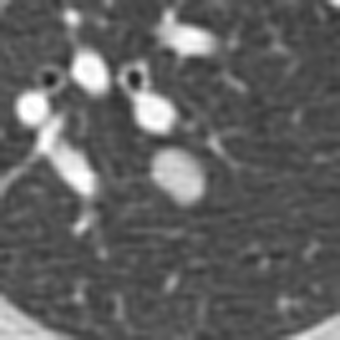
Thoracic CT, five enlarged axial slices from top to bottom, lung window (level -500, width 1500 HU).
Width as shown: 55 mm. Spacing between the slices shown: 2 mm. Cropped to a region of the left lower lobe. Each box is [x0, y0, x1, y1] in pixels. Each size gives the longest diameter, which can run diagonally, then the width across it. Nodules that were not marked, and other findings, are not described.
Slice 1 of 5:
A solid lung nodule is seen in the left lower lobe, surrounded by aerated lung; it measures about 11 by 9 mm on this slice. Position: [152, 152, 207, 212].
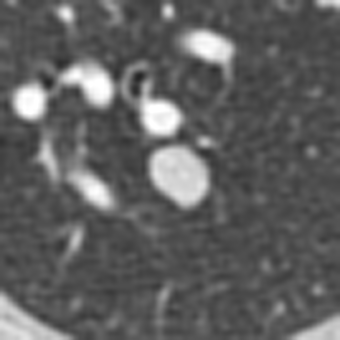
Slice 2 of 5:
There is a solid lung nodule in the left lower lobe, away from the chest wall, measuring about 11 by 9 mm. It lies within [152, 147, 212, 212].
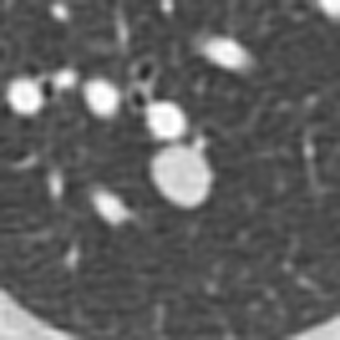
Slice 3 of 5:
Solid lung nodule in the left lower lobe, away from the chest wall, about 11 by 9 mm. It lies within [154, 147, 212, 210].
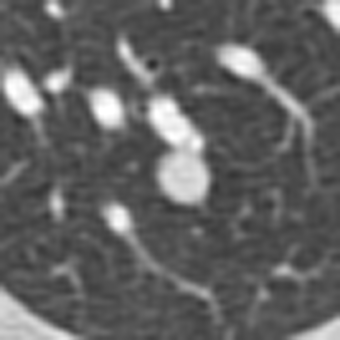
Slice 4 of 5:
Rounded solid lung nodule in the left lower lobe, away from the chest wall, about 10 by 8 mm. Its bounding box is [162, 149, 212, 207].
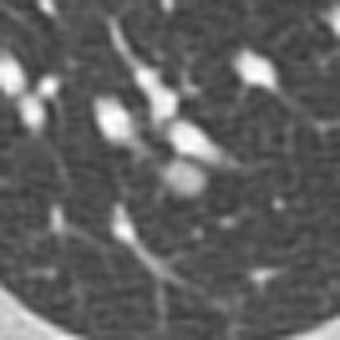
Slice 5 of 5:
Solid lung nodule in the left lower lobe, about 7 mm. It is larger on the slices above. Position: [167, 162, 207, 197].
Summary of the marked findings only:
Solid lung nodule in the left lower lobe. It has a volume of about 620 mm³ and a craniocaudal extent of 11 mm.